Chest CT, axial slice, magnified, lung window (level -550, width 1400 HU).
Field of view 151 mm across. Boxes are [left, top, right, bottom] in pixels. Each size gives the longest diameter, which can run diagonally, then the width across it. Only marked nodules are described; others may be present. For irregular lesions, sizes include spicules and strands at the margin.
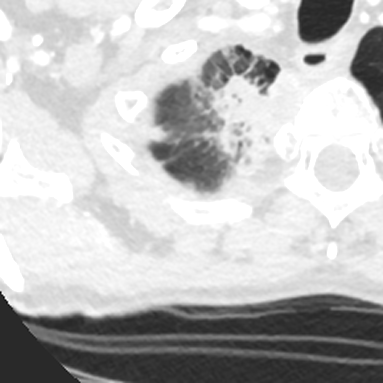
{"findings": "Mass in the lung, about 52 x 44 mm.", "position": "Its bounding box is [166, 56, 295, 174]."}